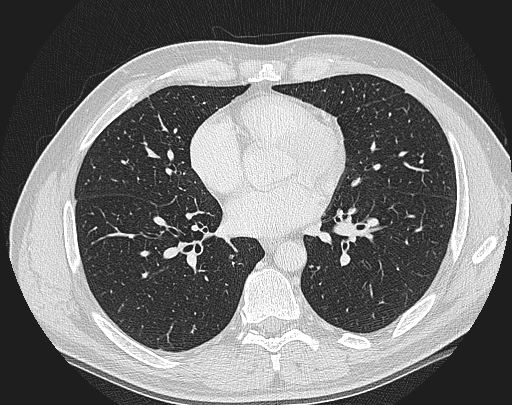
CT of the chest, axial image, lung window.
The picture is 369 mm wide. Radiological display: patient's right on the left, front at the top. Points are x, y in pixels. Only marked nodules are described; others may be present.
This slice shows two pulmonary nodules. (1) 4 mm pulmonary nodule in the right lung, surrounded by aerated lung, at (232, 257). (2) Pulmonary nodule, 3 mm, in the left lung, posterior, at (311, 266).